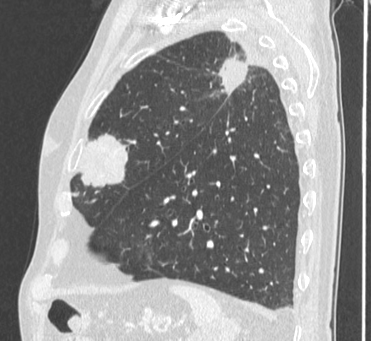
Thoracic CT, sagittal reconstruction, lung window (level -600, width 1600 HU).
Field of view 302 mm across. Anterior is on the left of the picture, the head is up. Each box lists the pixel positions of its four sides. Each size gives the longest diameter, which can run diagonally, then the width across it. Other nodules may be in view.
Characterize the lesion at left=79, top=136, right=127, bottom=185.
Solid mass in the mid lung, anterior, about 4.4 x 3.8 cm. It is dense throughout, with no ground-glass part.